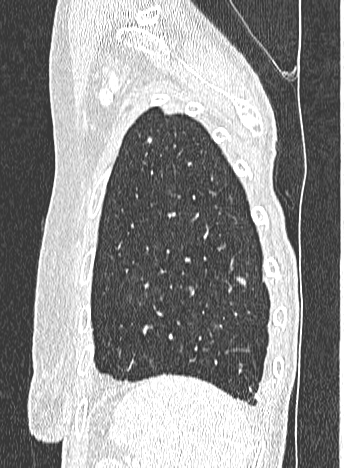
Thoracic CT, sagittal reformat, lung window settings.
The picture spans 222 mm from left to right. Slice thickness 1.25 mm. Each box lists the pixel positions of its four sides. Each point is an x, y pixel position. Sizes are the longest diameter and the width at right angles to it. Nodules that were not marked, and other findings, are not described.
{"findings": "Two nodules are seen on this plane. (1) 4 mm nodule in the upper lung, at (150, 139). (2) 6 by 4 mm nodule, posterior, within left=237, top=277, right=245, bottom=283.", "impression": "Multiple pulmonary nodules, up to 6 mm here."}